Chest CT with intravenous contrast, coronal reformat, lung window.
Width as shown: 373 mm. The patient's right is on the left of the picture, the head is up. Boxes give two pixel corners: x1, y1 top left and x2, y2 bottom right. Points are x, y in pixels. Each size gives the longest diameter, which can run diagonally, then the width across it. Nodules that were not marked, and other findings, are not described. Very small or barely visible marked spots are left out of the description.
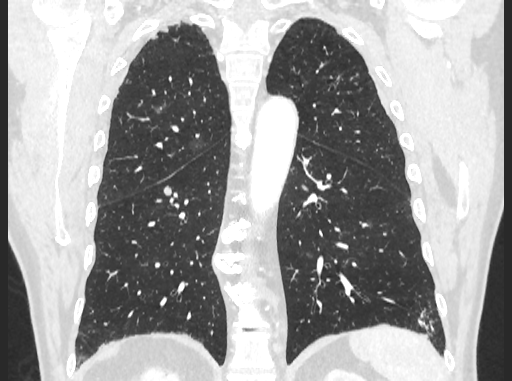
This plane shows at least two nodules. (1) Solid nodule, 0.7 x 0.6 cm, in the mid zone of the right lung, within x1=164 y1=187 x2=172 y2=195. (2) Nodule, 0.4 x 0.3 cm, in the left mid lung, at (304, 187).